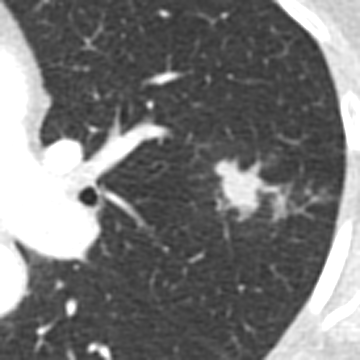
CT of the chest, transverse slice, magnified, lung window.
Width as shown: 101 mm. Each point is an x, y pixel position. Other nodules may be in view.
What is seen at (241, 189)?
Solid nodule, about 1.6 x 1.1 cm.